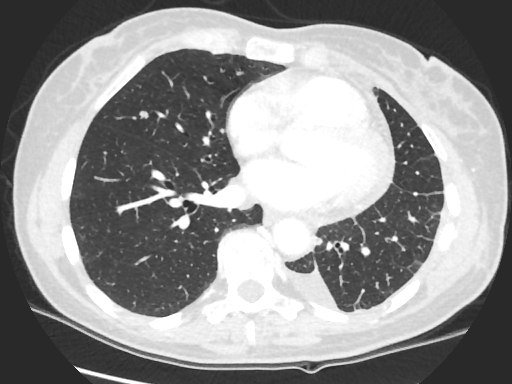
CT of the chest, contrast-enhanced, whole-chest slice followed by magnified views.
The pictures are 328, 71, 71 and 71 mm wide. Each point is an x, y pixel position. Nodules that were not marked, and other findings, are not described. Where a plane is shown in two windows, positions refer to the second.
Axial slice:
There is a solid lung nodule in the right lung, anterior, surrounded by aerated lung, measuring about 0.7 x 0.5 cm. Position: (143, 114).
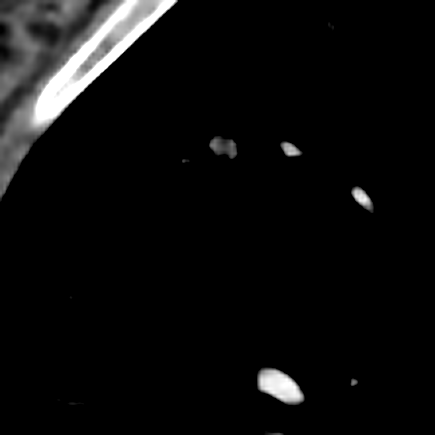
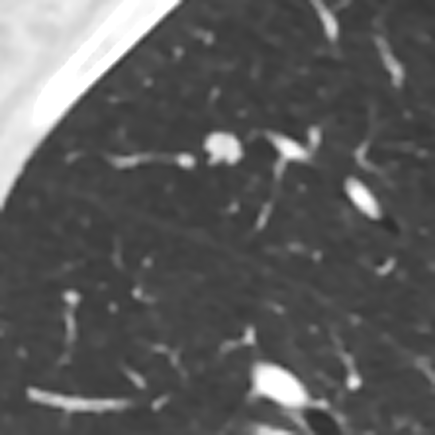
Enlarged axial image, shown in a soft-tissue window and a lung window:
Solid lung nodule in the right lung, away from the chest wall, about 0.7 x 0.5 cm. It is dense throughout, with no ground-glass part. Position: (222, 146).
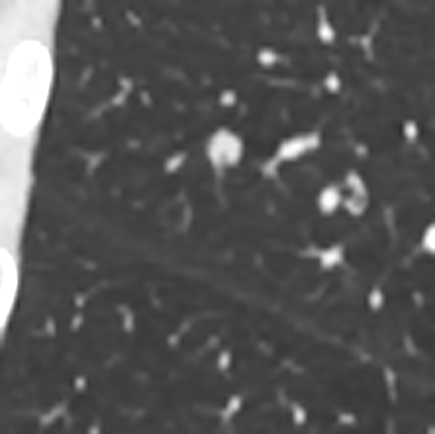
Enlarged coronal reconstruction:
Solid lung nodule in the right lung, about 0.6 x 0.6 cm. Position: (226, 148).
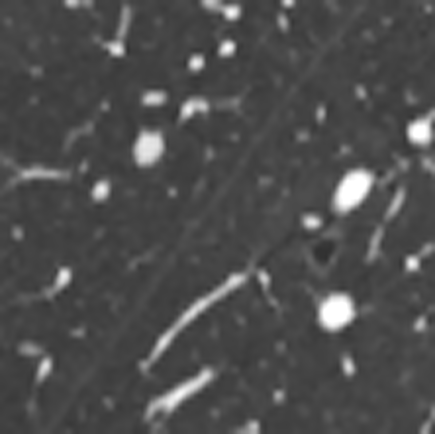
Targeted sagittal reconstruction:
Solid lung nodule in the right lung, about 0.7 x 0.5 cm. Position: (150, 146).
Conclusion: Solid lung nodule in the right lung. It measures 0.7 x 0.5 cm on its widest slice and 6 mm from top to bottom, volume about 97 mm³.